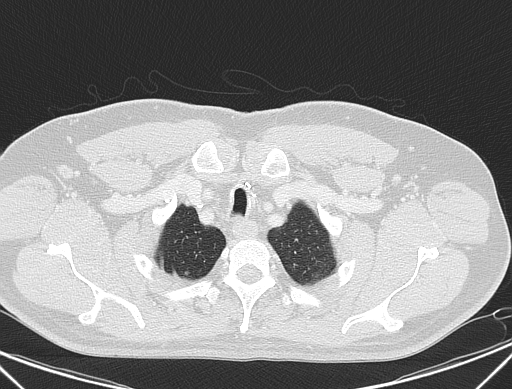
CT of the lungs with intravenous contrast, axial slice, lung window settings.
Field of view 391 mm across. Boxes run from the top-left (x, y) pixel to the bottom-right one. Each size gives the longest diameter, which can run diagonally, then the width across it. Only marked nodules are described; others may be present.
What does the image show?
A lung nodule is seen in the right apical lung, posteriorly; it measures about 5 x 3 mm on this slice.
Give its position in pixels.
Location on the image: (184, 272) to (190, 275).